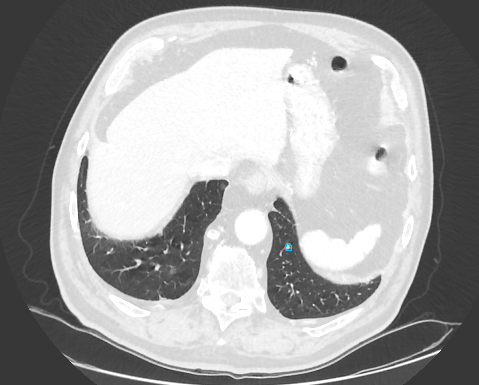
CT of the chest, axial slice, lung window settings.
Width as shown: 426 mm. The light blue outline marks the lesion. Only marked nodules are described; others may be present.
{"findings": "There is a nodule in the left lower zone, measuring about 5 mm.", "impression": "Left lower lung: nodule, 5 mm."}